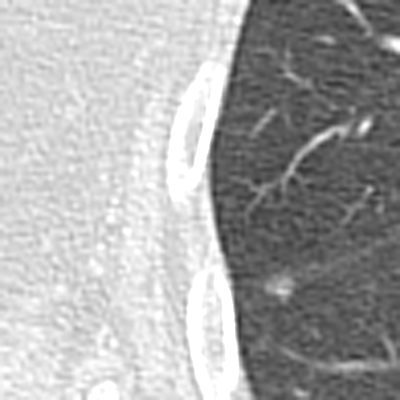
Chest CT, enlarged transverse slice, lung window settings.
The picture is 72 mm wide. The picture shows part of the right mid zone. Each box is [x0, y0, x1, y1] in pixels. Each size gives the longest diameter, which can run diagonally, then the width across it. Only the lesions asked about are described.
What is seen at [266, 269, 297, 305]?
Nodule in the right mid lung, close to the pleura, about 0.7 x 0.6 cm.